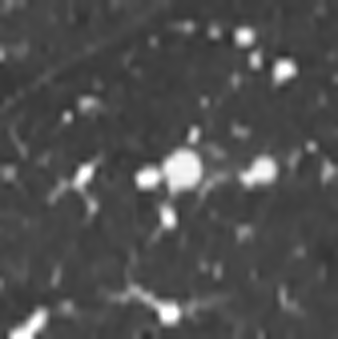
Chest CT, sagittal reformatted image, magnified, lung window settings.
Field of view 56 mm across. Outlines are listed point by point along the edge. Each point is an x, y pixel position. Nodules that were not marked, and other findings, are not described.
Findings: This plane shows a solid nodule of about 7 mm in the lung. It is dense throughout, with no ground-glass part. Outline: 176,151 169,165 173,184 197,187 203,171 199,153.
Summary: Solid nodule in the lung, 7 mm in average diameter.